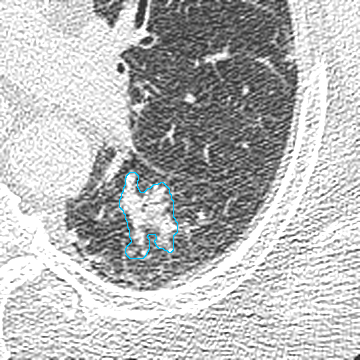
Thoracic CT, axial slice, magnified, lung window (level -600, width 1500 HU).
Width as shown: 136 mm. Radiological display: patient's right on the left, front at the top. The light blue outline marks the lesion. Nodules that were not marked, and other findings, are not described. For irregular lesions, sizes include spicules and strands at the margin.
{"findings": "Solid mass in the lung, about 33 by 25 mm."}